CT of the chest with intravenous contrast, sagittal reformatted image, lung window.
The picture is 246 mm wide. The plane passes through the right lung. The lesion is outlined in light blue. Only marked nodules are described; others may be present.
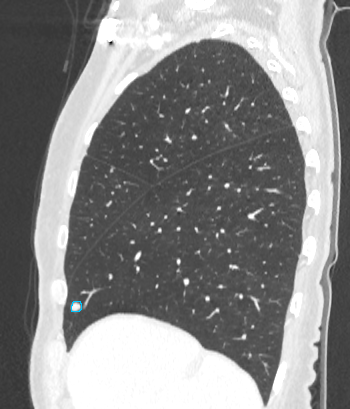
- Findings: A solid lung nodule is seen in the right lung, anteriorly; it measures about 0.7 x 0.6 cm on this plane.
- Appearance: It is dense throughout, with no ground-glass part.